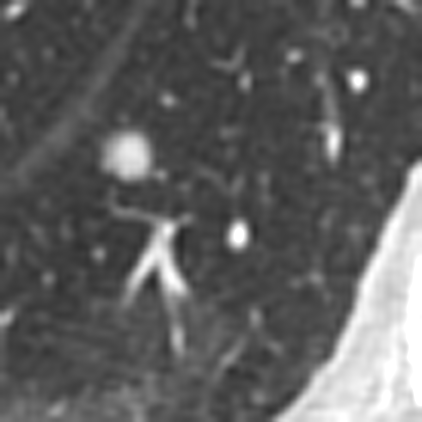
Thoracic CT, series of four magnified axial images, cranial to caudal, lung window settings.
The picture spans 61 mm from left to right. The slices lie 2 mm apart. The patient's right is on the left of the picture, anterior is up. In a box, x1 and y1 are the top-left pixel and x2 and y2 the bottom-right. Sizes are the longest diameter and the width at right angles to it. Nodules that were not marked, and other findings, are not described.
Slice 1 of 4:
This slice shows a solid nodule of about 8 mm in the lung. It lies within x1=104 y1=129 x2=158 y2=182.
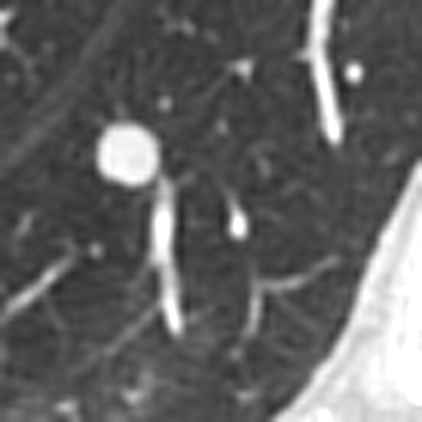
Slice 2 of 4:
A rounded solid nodule is seen in the lung, surrounded by aerated lung; it measures about 11 by 11 mm on this slice. It is dense throughout, with no ground-glass part. Its bounding box is x1=98 y1=122 x2=170 y2=194.
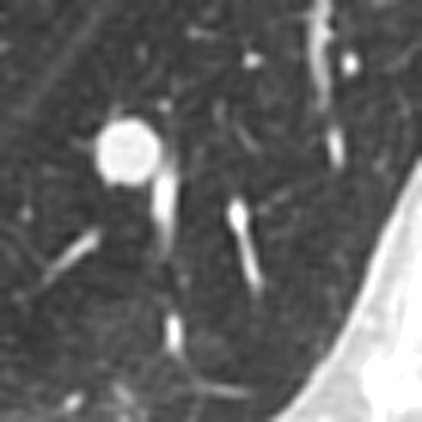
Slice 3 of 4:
Rounded solid nodule in the lung, away from the chest wall, about 11 by 11 mm. Position: x1=98 y1=116 x2=170 y2=189.
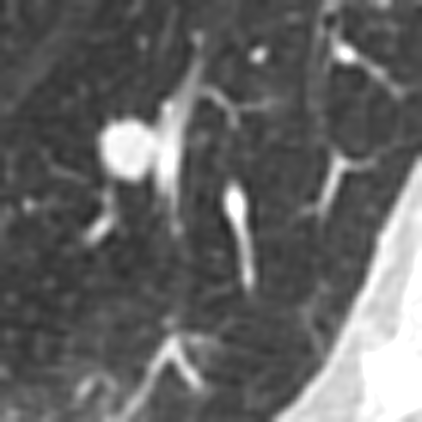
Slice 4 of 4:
A solid nodule is seen in the lung; it measures about 10 by 9 mm on this slice. Location on the image: x1=104 y1=116 x2=164 y2=186.
Impression: Solid nodule in the lung, up to 11 mm on these images.